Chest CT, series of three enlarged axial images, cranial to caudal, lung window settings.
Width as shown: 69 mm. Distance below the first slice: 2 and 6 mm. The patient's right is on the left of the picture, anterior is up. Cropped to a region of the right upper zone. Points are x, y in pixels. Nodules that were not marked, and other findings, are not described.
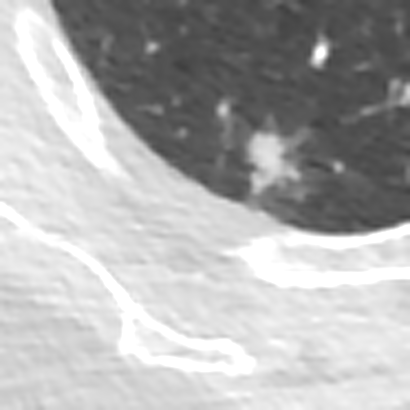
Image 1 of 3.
This slice shows a solid nodule of about 0.5 x 0.4 cm in the right upper zone. It is larger on the slices below. Location on the image: (268, 152).
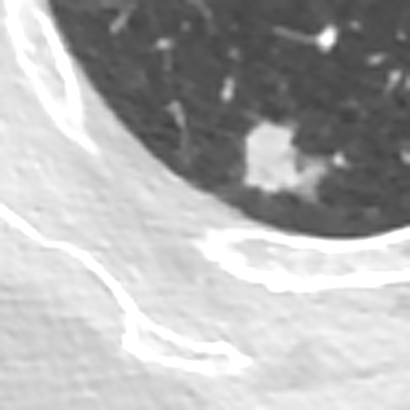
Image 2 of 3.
At this level it is about 1.1 x 1.0 cm.
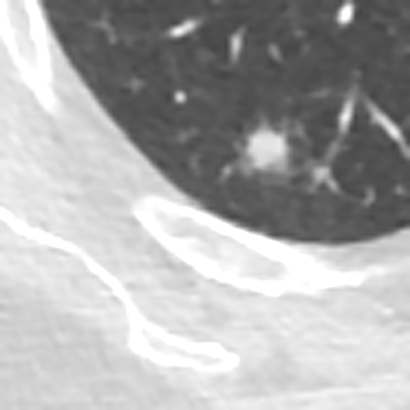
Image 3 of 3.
It measures about 0.6 x 0.5 cm on this slice. It is larger on the slices above. Location on the image: (268, 151).
IMPRESSION: Solid nodule in the upper zone of the right lung, up to 1.1 cm on these images.